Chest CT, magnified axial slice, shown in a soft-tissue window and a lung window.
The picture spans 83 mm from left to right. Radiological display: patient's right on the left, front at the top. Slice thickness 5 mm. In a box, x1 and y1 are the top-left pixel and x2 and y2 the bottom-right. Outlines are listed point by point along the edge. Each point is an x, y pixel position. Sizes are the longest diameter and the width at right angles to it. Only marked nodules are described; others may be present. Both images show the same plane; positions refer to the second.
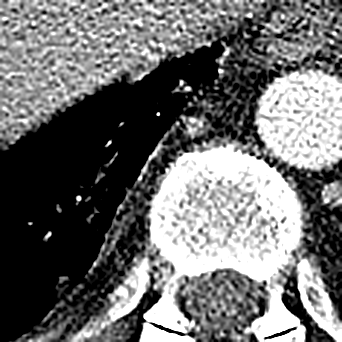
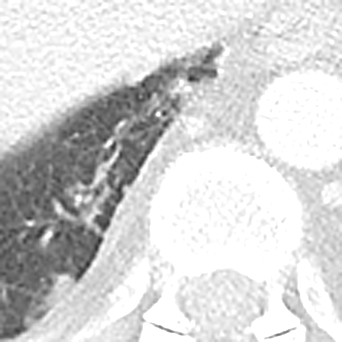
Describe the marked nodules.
Three nodules are seen on this slice. (1) 1.1 x 0.5 cm nodule, within x1=47 y1=271 x2=77 y2=312. (2) 1.8 x 1.1 cm nodule, within x1=67 y1=160 x2=118 y2=228. (3) 0.8 x 0.6 cm nodule, outline 176,78 168,86 168,96 184,103 198,92 199,85.